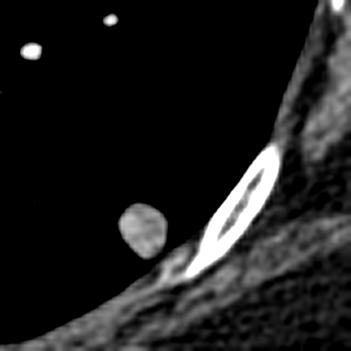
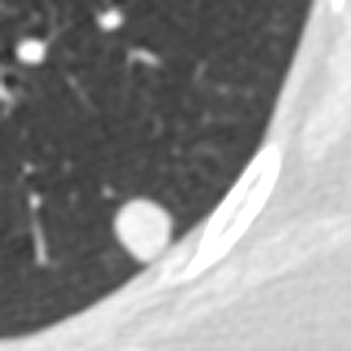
CT of the lungs, one lung nodule in several planes.
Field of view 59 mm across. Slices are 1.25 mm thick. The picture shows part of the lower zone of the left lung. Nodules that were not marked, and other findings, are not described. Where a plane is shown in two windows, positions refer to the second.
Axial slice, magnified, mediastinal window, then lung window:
This slice shows a solid lung nodule of about 11 x 11 mm in the lower zone of the left lung, abutting the pleura. It is of uniform soft-tissue density and hides the vessels within it. It is of soft-tissue attenuation, about 40 HU.
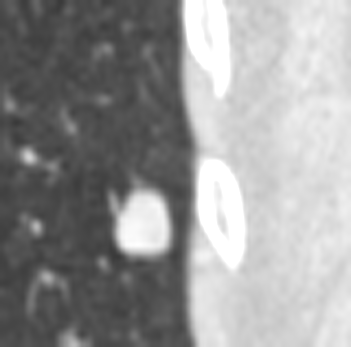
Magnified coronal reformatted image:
It measures about 12 x 10 mm on this plane.
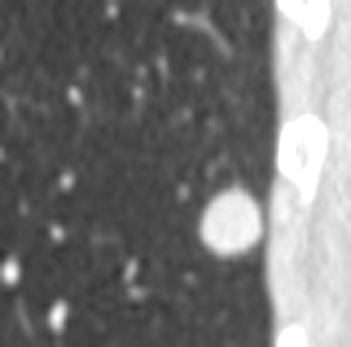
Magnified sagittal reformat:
At this level it is about 12 x 11 mm.
Impression: Solid lung nodule in the lower zone of the left lung. It is 11 x 11 mm at its widest and spans 10 mm craniocaudally.